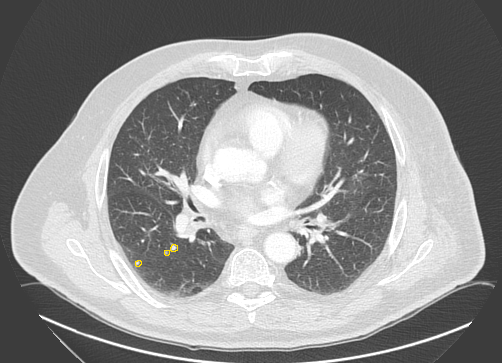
Thoracic CT with intravenous contrast, axial image at the level of the middle lung zones, lung window (level -600, width 1600 HU).
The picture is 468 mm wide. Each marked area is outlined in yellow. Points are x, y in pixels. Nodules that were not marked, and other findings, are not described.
- Findings: This slice shows three pulmonary nodules. (1) Lung nodule, 5 mm, in the mid zone of the right lung, posteriorly, subpleural, at (138, 263). (2) 4 mm lung nodule in the right mid lung, posteriorly, surrounded by aerated lung, at (166, 252). (3) Lung nodule, 6 mm, in the mid zone of the right lung, posterior, surrounded by aerated lung, at (174, 247).
- Impression: Multiple pulmonary nodules in the right lung, up to 6 mm here.